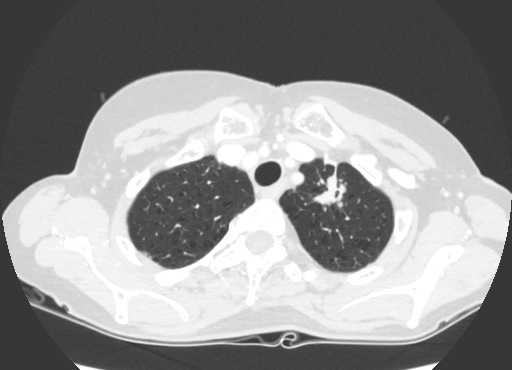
CT of the lungs, transverse slice at the level of the upper lung zones, lung window settings.
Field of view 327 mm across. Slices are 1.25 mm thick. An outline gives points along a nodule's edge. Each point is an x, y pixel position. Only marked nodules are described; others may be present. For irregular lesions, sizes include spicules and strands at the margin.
This slice shows a solid lung nodule of about 22 x 14 mm in the left upper lung. Its edge follows 335,173 328,179 329,190 314,199 323,203 333,203 341,198 345,188 340,185 338,190 336,188.